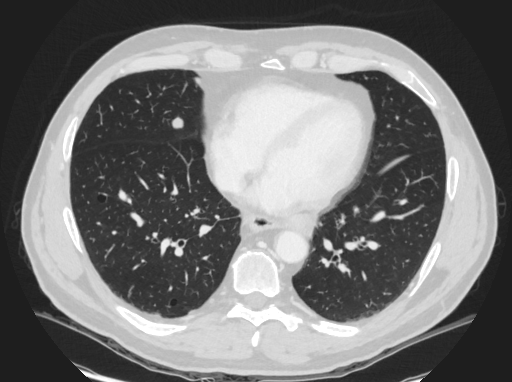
Thoracic CT, transverse slice, lung window settings.
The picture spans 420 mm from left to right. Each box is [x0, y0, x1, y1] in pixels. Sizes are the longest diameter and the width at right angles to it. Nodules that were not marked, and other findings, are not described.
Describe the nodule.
This slice shows a solid lung nodule of about 8 mm in the lower zone of the right lung, anteriorly.
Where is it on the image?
Position: [173, 118, 181, 126].